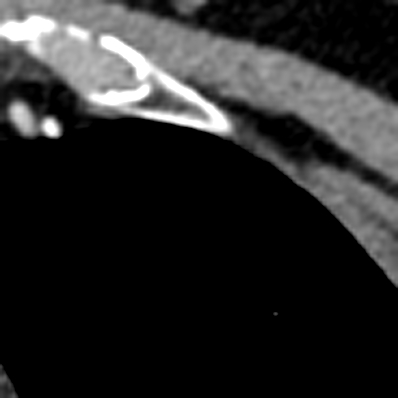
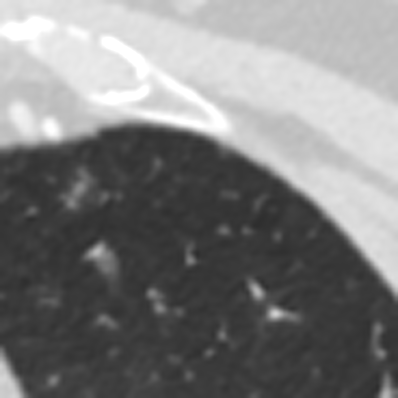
CT of the chest, targeted axial slice, mediastinal window, then lung window.
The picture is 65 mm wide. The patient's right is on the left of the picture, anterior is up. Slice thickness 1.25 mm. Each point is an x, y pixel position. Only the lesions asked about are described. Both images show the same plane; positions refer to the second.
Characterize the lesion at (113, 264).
Nodule in the lung, away from the chest wall, about 0.4 x 0.4 cm.